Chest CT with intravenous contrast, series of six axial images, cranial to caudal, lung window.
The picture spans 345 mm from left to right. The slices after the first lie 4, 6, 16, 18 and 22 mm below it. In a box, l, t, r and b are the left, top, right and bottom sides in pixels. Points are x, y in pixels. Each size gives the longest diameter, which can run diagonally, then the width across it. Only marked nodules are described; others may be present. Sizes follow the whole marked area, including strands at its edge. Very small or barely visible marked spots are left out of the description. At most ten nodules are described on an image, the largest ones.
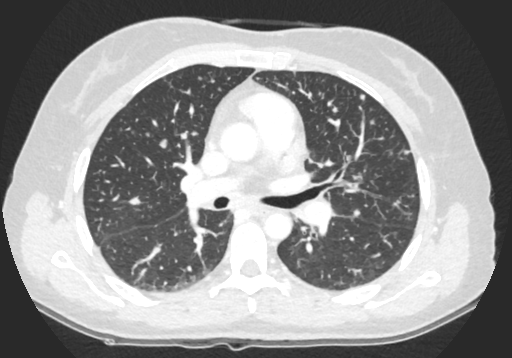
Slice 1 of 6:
11 nodules are seen on this slice. (1) Lung nodule, 9 x 6 mm, in the right mid zone, away from the chest wall, within l=128, t=196, r=140, b=204. (2) Lung nodule, 8 x 6 mm, in the mid zone of the right lung, surrounded by aerated lung, within l=158, t=138, r=166, b=149. (3) 6 mm lung nodule in the right mid zone, surrounded by aerated lung, within l=180, t=132, r=187, b=139. (4) 5 mm lung nodule in the right mid lung, posteriorly, subpleural, within l=186, t=265, r=192, b=272. (5) 5 mm lung nodule in the left mid lung, anterior, away from the chest wall, within l=332, t=107, r=338, b=112. (6) 5 mm lung nodule in the left mid lung, away from the chest wall, within l=346, t=155, r=352, b=161. (7) 6 x 4 mm lung nodule in the left mid zone, surrounded by aerated lung, within l=354, t=209, r=360, b=216. (8) 5 mm lung nodule in the mid zone of the left lung, anterior, against the costal pleura, within l=360, t=94, r=366, b=100. (9) 4 mm lung nodule in the left mid lung, anteriorly, at (373, 121). (10) Lung nodule, 4 mm, in the left mid lung, in contact with the chest wall pleura, within l=404, t=150, r=410, b=155.
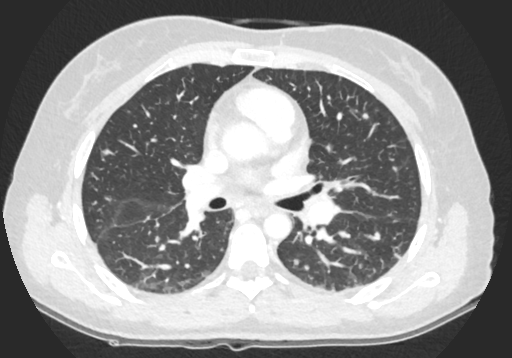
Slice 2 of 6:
Five nodules are seen on this slice. (1) Lung nodule, 5 mm, in the right mid lung, peripheral, within l=103, t=149, r=109, b=155. (2) 4 mm lung nodule in the left mid zone, posterior, at (296, 261). (3) Lung nodule, 5 x 3 mm, in the mid zone of the left lung, posterior, at (306, 267). (4) Lung nodule, 6 mm, in the left mid lung, anteriorly, within l=362, t=113, r=369, b=119. (5) Lung nodule, 6 x 4 mm, in the mid zone of the left lung, posterior, at (378, 234).
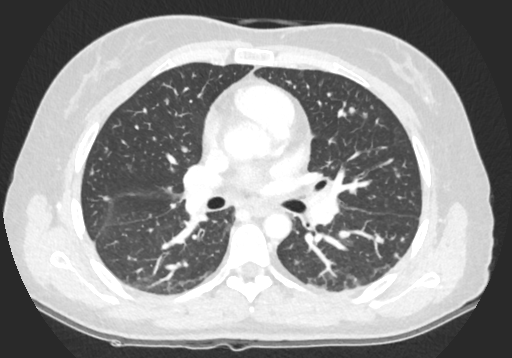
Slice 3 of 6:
There are ten pulmonary nodules on this slice. (1) Lung nodule, 5 mm, in the right mid zone, within l=103, t=195, r=110, b=201. (2) 3 mm lung nodule in the mid zone of the right lung, away from the chest wall, at (150, 214). (3) Lung nodule, 4 mm, in the mid zone of the right lung, at (170, 189). (4) 5 mm lung nodule in the mid zone of the right lung, within l=170, t=205, r=176, b=209. (5) 7 x 5 mm lung nodule in the right mid lung, within l=180, t=145, r=188, b=153. (6) 4 mm lung nodule in the left mid zone, posterior, within l=294, t=259, r=300, b=265. (7) Lung nodule, 5 mm, in the left mid lung, anterior, at (351, 110). (8) 6 x 4 mm lung nodule in the left mid zone, anteriorly, at (365, 114). (9) Lung nodule, 3 mm, in the mid zone of the left lung, posteriorly, at (395, 255). (10) Lung nodule, 4 mm, in the left mid zone, posteriorly, subpleural, at (402, 239).
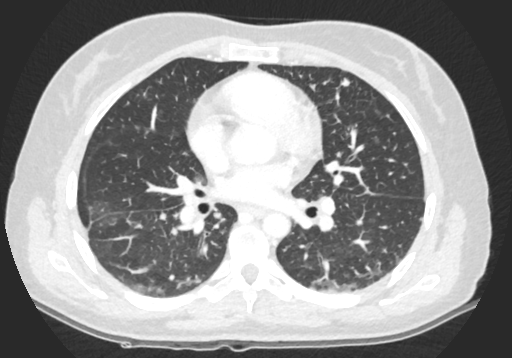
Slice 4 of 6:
This slice shows at least six nodules. (1) Lung nodule, 6 mm, in the right mid zone, posterior, within l=170, t=227, r=177, b=235. (2) Lung nodule, 5 mm, in the right mid zone, abutting the mediastinal or hilar structures, within l=172, t=212, r=178, b=219. (3) Solid lung nodule, 6 mm, in the mid zone of the right lung, within l=213, t=212, r=221, b=219. (4) Lung nodule, 4 mm, in the left mid lung, surrounded by aerated lung, within l=336, t=152, r=342, b=157. (5) 7 mm lung nodule in the mid zone of the left lung, anterior, close to the pleura, within l=342, t=77, r=350, b=86. (6) 5 mm lung nodule in the left mid zone, within l=356, t=220, r=363, b=225.
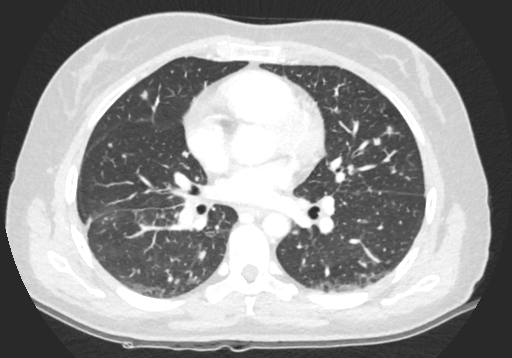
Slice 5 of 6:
There are ten pulmonary nodules on this slice. (1) 4 mm lung nodule in the right mid zone, subpleural, within l=107, t=143, r=113, b=147. (2) Lung nodule, 4 mm, in the mid zone of the right lung, surrounded by aerated lung, at (124, 156). (3) 9 x 6 mm lung nodule in the mid zone of the right lung, anteriorly, close to the pleura, within l=140, t=89, r=148, b=101. (4) 6 mm lung nodule in the right mid lung, abutting the mediastinal or hilar structures, within l=182, t=150, r=189, b=158. (5) Lung nodule, 5 mm, in the right mid zone, against the mediastinum or hilum, at (197, 178). (6) Lung nodule, 5 x 3 mm, in the left mid lung, posteriorly, abutting the mediastinal or hilar structures, within l=292, t=230, r=299, b=234. (7) Lung nodule, 4 mm, in the mid zone of the left lung, anterior, away from the chest wall, at (338, 112). (8) 9 x 6 mm lung nodule in the left mid lung, away from the chest wall, within l=347, t=163, r=354, b=176. (9) Lung nodule, 6 mm, in the left mid lung, away from the chest wall, within l=374, t=138, r=381, b=145. (10) 6 x 4 mm lung nodule in the left mid zone, anteriorly, subpleural, at (389, 129).
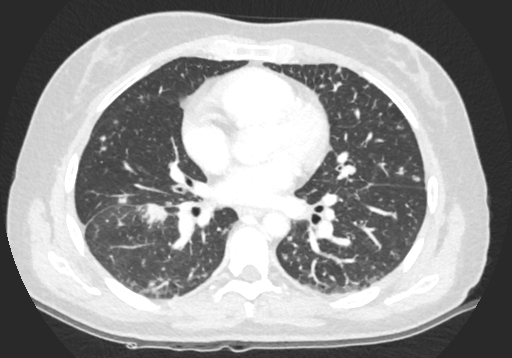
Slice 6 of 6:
At least 11 nodules are seen on this slice. (1) 4 mm lung nodule in the right lung, peripheral, within l=100, t=136, r=106, b=140. (2) 5 mm lung nodule in the right mid lung, peripheral, within l=100, t=147, r=107, b=151. (3) Lung nodule, 4 mm, in the right lung, anteriorly, at (115, 122). (4) Lung nodule, 6 mm, in the right lung, away from the chest wall, within l=119, t=197, r=126, b=203. (5) 5 mm lung nodule in the right lung, posterior, peripheral, within l=148, t=281, r=155, b=286. (6) Cluster of touching nodules or irregular nodule, 22 x 16 mm, in the right lower lobe, within l=142, t=202, r=171, b=224. (7) 5 mm lung nodule in the left lung, posterior, at (286, 257). (8) Lung nodule, 6 x 4 mm, in the left mid lung, posteriorly, abutting the mediastinal or hilar structures, at (290, 237). (9) 5 mm lung nodule in the mid zone of the left lung, at (401, 170). (10) Lung nodule, 6 x 4 mm, in the left lung, close to the pleura, within l=412, t=176, r=420, b=181.
Impression: These slices show multiple nodules in both lungs.